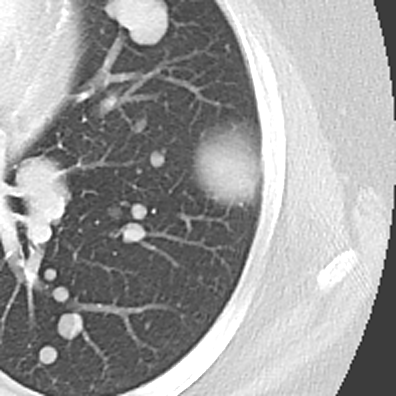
Chest CT, magnified axial slice, lung window.
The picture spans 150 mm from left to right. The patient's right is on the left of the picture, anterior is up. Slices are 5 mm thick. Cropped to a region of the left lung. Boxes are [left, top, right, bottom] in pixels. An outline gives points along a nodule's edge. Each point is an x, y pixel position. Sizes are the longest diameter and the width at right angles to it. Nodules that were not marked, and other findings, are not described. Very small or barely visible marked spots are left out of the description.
This slice shows at least nine lesions. (1) Nodule, 2.5 x 2.2 cm, in the left lung, outline 33,159 25,162 20,170 22,201 28,217 35,224 43,224 45,212 51,206 67,202 71,196 71,187 61,165 55,161. (2) Nodule, 0.9 x 0.8 cm, in the left lung, peripheral, outline 45,346 36,353 41,365 50,367 59,361 59,352 55,348. (3) Nodule, 0.5 x 0.5 cm, in the left lung, within [44, 267, 55, 280]. (4) Nodule, 0.7 x 0.6 cm, in the left lung, surrounded by aerated lung, within [54, 287, 67, 304]. (5) Nodule, 1.0 x 0.9 cm, in the left lung, surrounded by aerated lung, outline 77,316 68,316 60,325 60,331 68,341 76,337 83,327 83,322. (6) 0.9 x 0.6 cm nodule in the left lung, away from the chest wall, outline 130,225 125,228 123,239 133,242 144,235 144,230. (7) 0.7 x 0.6 cm nodule in the left lung, surrounded by aerated lung, outline 135,203 131,207 131,214 135,220 143,220 146,217 146,208 143,203. (8) Nodule, 0.7 x 0.6 cm, in the left lung, surrounded by aerated lung, outline 151,153 149,164 152,168 159,168 165,162 164,154 161,151. (9) 3.3 x 2.6 cm solid mass in the left lung, outline 223,125 213,131 203,143 193,171 204,196 218,204 238,206 248,202 256,188 258,133 250,125.